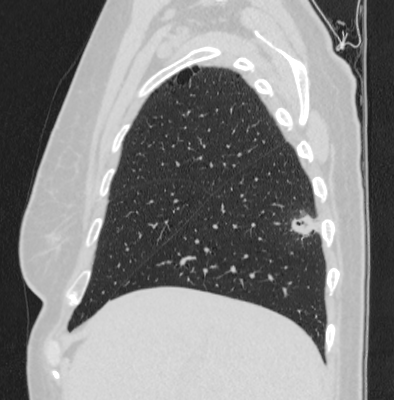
Thoracic CT, non-contrast, sagittal reconstruction, lung window settings.
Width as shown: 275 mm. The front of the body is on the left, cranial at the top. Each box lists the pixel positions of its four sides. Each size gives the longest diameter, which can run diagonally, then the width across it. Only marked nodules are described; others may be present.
- Findings: Solid nodule in the lung, posterior, about 19 x 15 mm.
- Position: left=291, top=216, right=316, bottom=235.